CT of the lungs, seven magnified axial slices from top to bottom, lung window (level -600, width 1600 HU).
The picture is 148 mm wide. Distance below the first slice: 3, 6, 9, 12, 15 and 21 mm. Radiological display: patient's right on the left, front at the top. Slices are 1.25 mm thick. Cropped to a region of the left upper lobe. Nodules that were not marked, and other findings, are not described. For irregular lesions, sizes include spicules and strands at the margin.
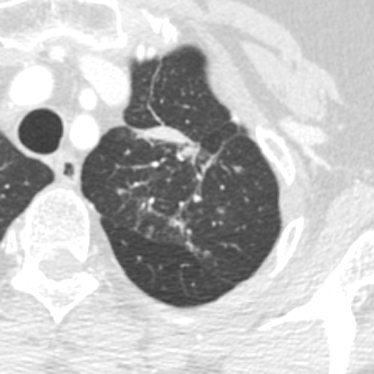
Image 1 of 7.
Solid mass in the left upper lobe, about 1.8 x 0.6 cm. This slice passes near its upper edge.
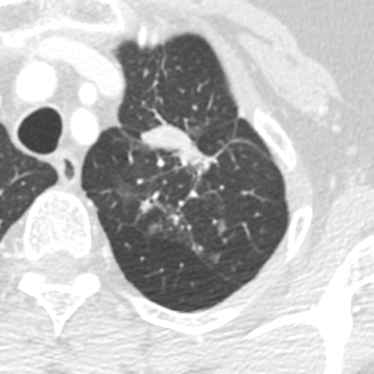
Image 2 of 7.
Solid mass in the left upper lobe, about 2.4 x 1.2 cm. It is larger on the slices below.
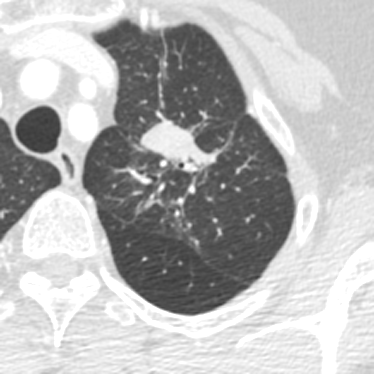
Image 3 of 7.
This slice shows a solid mass of about 3.1 x 1.5 cm in the left upper lobe.
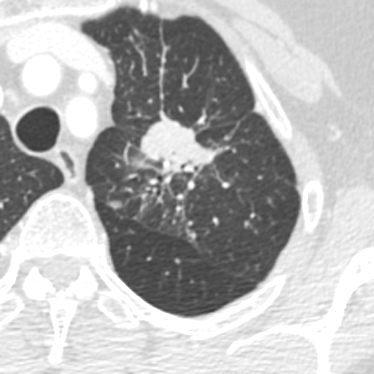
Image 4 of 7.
A solid mass is seen in the left upper lobe, surrounded by aerated lung; it measures about 3.1 x 1.7 cm on this slice.
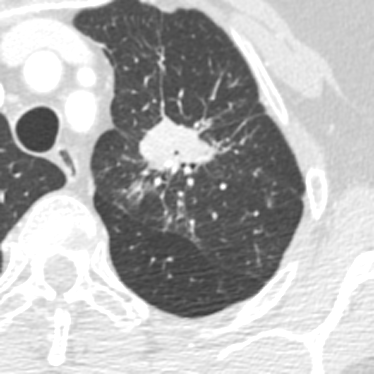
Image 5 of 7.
A solid mass is seen in the left upper lobe, away from the chest wall; it measures about 2.9 x 2.2 cm on this slice.
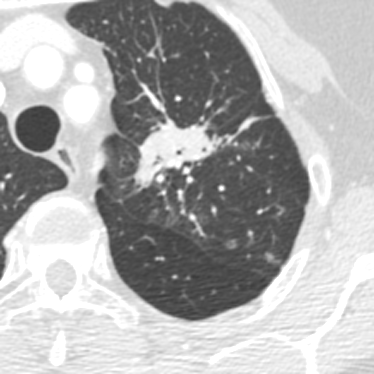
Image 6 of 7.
A solid mass is seen in the left upper lobe, away from the chest wall; it measures about 3.4 x 2.1 cm on this slice.
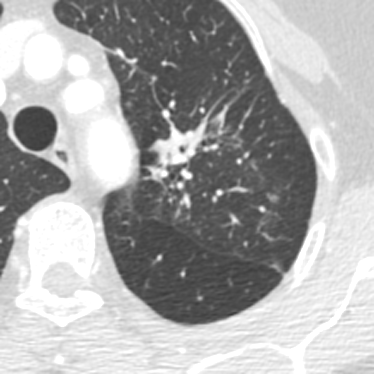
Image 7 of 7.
This slice shows a solid mass of about 1.9 x 0.9 cm in the left upper lobe. It is larger on the slices above.
Summary: Solid mass in the left upper lobe. It is 3.4 x 2.1 cm at its widest and spans 24 mm craniocaudally.